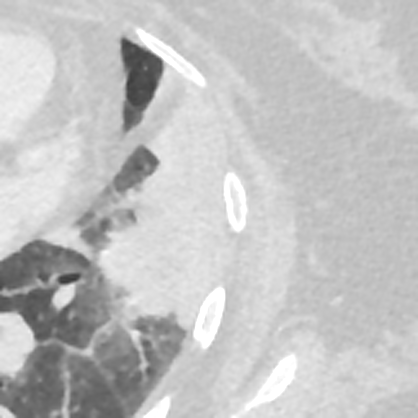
Chest CT, magnified axial slice, lung window (level -500, width 1500 HU).
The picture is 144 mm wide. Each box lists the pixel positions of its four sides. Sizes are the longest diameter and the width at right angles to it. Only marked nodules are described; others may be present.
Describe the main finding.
There is a solid mass in the lung, abutting the pleura, measuring about 8.2 x 4.4 cm.
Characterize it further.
It is of uniform soft-tissue density and hides the vessels within it.
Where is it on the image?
Its bounding box is left=101, top=90, right=231, bottom=327.